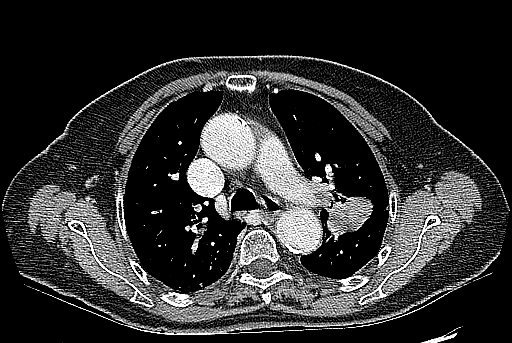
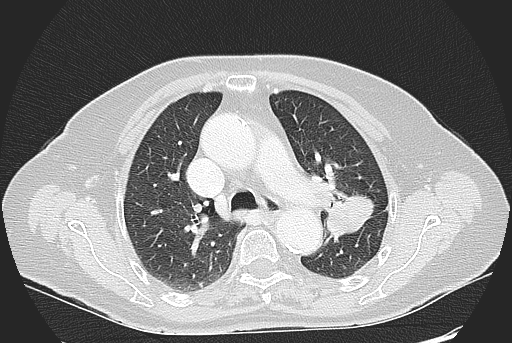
Thoracic CT with intravenous contrast, axial image, shown in a soft-tissue window and a lung window.
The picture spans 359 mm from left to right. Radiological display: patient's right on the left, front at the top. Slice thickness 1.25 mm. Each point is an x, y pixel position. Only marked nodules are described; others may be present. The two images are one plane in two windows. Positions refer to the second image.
A solid mass is seen in the left upper lobe, against the mediastinum or hilum; it measures about 3.7 x 2.6 cm on this slice. On the soft-tissue window it remains visible, about 80 HU. Location on the image: (346, 218).